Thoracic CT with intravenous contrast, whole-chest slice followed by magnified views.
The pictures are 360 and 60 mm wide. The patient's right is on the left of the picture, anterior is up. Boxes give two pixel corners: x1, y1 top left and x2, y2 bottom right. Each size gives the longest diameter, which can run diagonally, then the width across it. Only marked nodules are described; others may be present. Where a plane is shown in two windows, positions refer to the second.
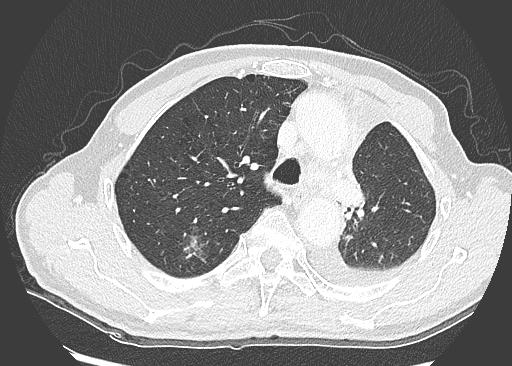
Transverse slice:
Subsolid nodule in the right upper zone, posteriorly, about 13 by 9 mm. Position: x1=190 y1=236 x2=204 y2=251.
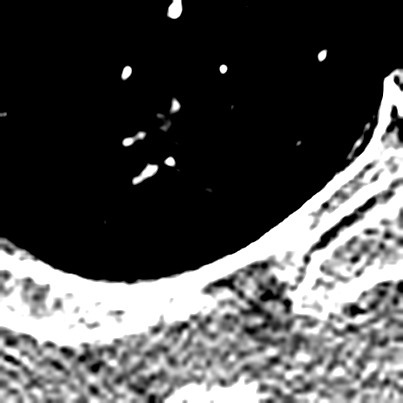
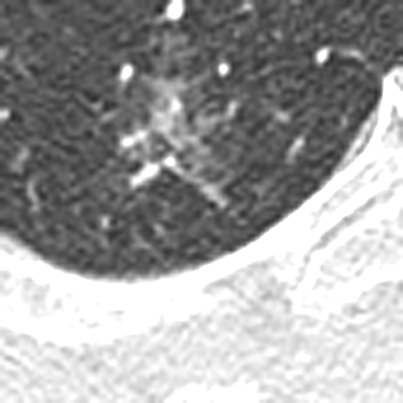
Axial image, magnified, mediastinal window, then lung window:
This slice shows a subsolid nodule of about 13 by 9 mm in the lung. Location on the image: x1=150 y1=80 x2=219 y2=154.
IMPRESSION: Subsolid nodule in the upper zone of the right lung, up to 13 mm on these images.